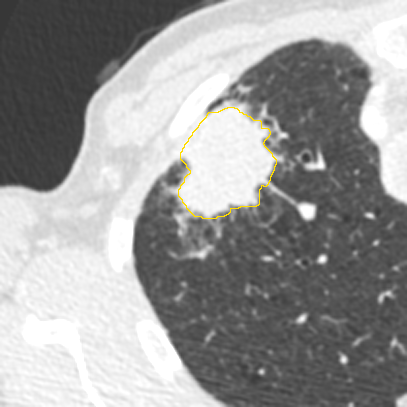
Thoracic CT, targeted transverse slice, lung window (level -600, width 1500 HU).
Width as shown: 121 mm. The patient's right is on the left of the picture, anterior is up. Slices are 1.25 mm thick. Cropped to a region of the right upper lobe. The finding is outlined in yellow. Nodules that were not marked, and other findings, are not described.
FINDINGS: This slice shows a solid lung mass of about 3.4 x 2.7 cm in the right upper lobe.